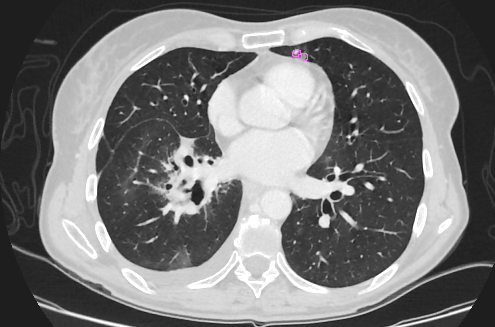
CT of the chest with intravenous contrast, axial slice, lung window (level -450, width 1500 HU).
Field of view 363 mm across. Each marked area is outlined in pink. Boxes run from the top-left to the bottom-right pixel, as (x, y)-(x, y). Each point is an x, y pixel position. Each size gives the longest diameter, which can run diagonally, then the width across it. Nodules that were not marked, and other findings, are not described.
There are two pulmonary nodules on this slice. (1) Nodule, 5 mm, in the left lung, anteriorly, within (293, 50)-(299, 55). (2) 4 mm nodule in the left lung, anterior, at (304, 56).